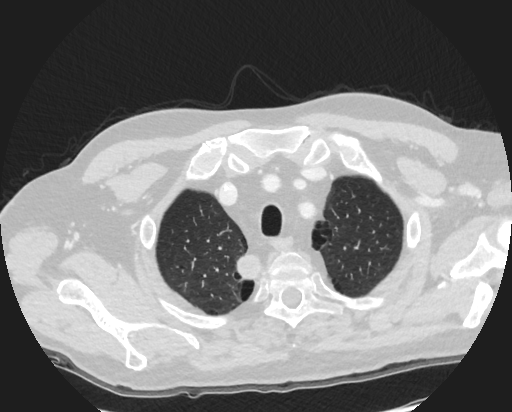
Chest CT, axial slice, lung window.
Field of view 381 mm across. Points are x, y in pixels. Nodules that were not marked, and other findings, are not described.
Findings: Solid mass in the right upper lobe, about 19 by 19 mm. It is larger on the slices below. Position: (249, 267).